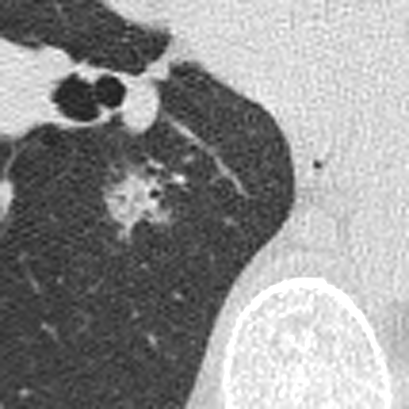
CT of the chest, series of five enlarged axial images, cranial to caudal, lung window settings.
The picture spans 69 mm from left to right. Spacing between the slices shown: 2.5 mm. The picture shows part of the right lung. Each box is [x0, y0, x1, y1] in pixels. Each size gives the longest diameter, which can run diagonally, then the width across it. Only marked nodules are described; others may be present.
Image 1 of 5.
There is a nodule in the right lung, measuring about 9 mm. This slice passes near its upper edge. Its bounding box is [107, 180, 160, 228].
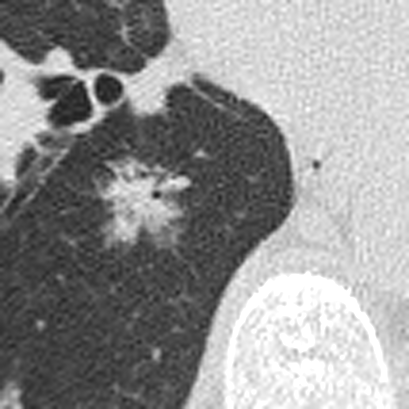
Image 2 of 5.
It measures about 16 by 14 mm on this slice. Its bounding box is [103, 161, 185, 247].
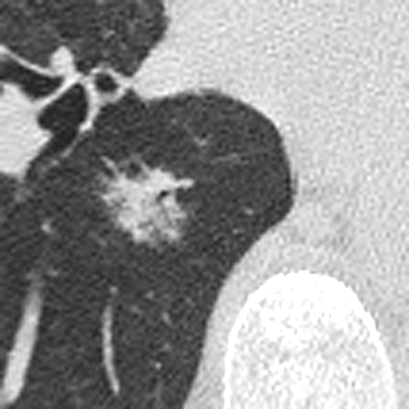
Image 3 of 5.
At this level it is about 16 by 13 mm. Position: [103, 168, 186, 247].
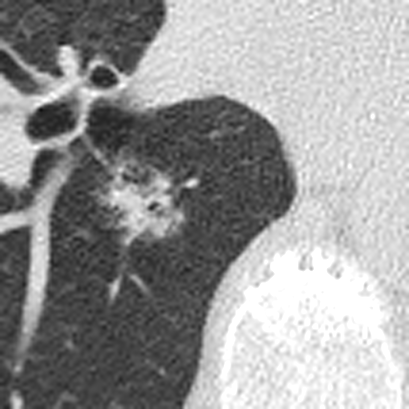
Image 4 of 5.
At this level it is about 12 by 11 mm. Its bounding box is [112, 180, 182, 240].
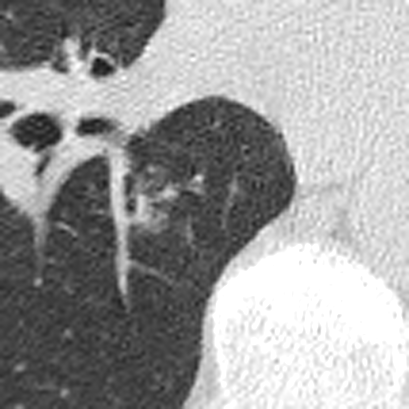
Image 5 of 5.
The nodule measures about 9 by 7 mm here. This slice passes near its lower edge. It lies within [138, 185, 182, 236].
Conclusion: Nodule in the right lung. It has a volume of about 1.2 mL and a craniocaudal extent of 16 mm.